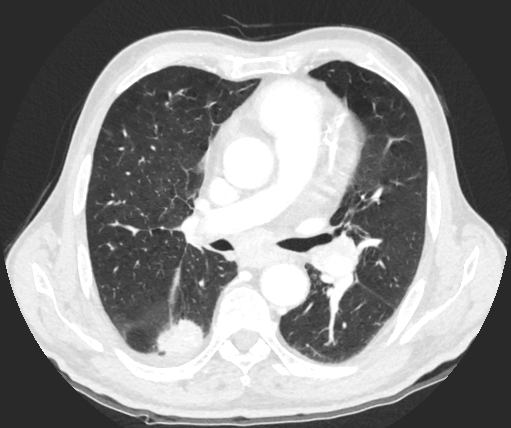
Chest CT, contrast-enhanced, series of four axial images, cranial to caudal, lung window settings.
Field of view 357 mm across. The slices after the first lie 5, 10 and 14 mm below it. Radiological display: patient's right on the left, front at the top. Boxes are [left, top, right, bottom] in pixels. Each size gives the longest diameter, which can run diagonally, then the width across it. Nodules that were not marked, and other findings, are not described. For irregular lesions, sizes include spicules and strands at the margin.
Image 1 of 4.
Two lesions are seen on this slice. (1) 32 by 25 mm solid mass in the right mid zone, posterior, within [158, 319, 202, 357]. (2) 37 by 18 mm solid mass in the mid zone of the left lung, within [304, 237, 356, 264].
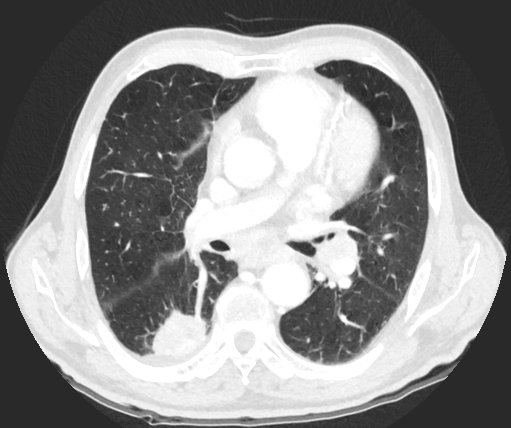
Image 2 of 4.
Two lesions are seen on this slice. (1) Solid mass, 40 by 32 mm, in the right mid lung, posteriorly, within [152, 309, 206, 357]. (2) 31 by 25 mm solid mass in the left mid lung, within [314, 232, 357, 266].
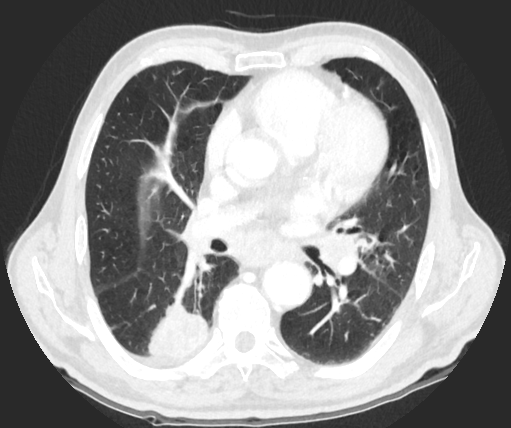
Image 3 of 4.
This slice shows two pulmonary lesions. (1) Solid mass, 44 by 36 mm, in the mid zone of the right lung, posteriorly, within [150, 300, 207, 356]. (2) 27 by 26 mm solid mass in the left mid zone, within [320, 235, 356, 271].
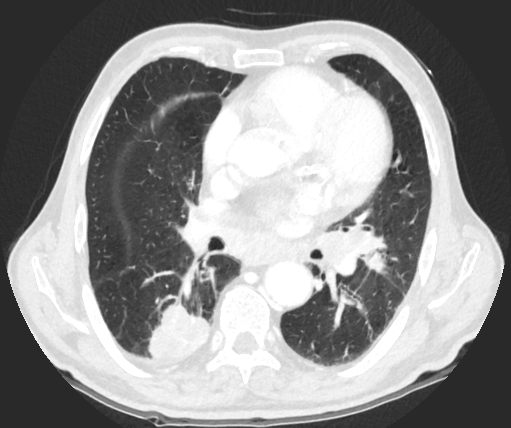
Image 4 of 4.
Two lesions are seen on this slice. (1) Solid mass, 46 by 36 mm, in the right mid lung, posterior, within [150, 305, 210, 358]. (2) Solid mass, 47 by 34 mm, in the left mid zone, within [322, 225, 385, 272].
IMPRESSION: These slices show two lesions, one in each lung.